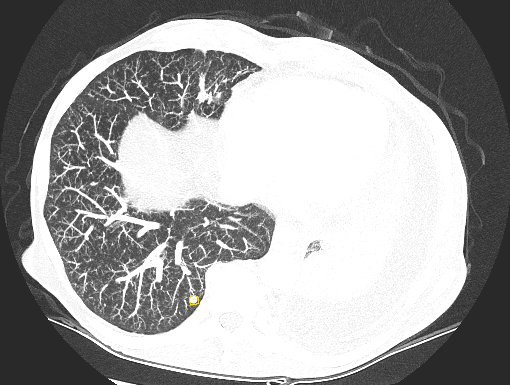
CT of the lungs, axial maximum intensity projection, 11 mm slab, lung window.
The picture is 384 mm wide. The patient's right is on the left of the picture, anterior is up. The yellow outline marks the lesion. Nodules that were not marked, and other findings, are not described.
A solid nodule is seen in the right lower lobe, posterior; it measures about 6 mm on this projection.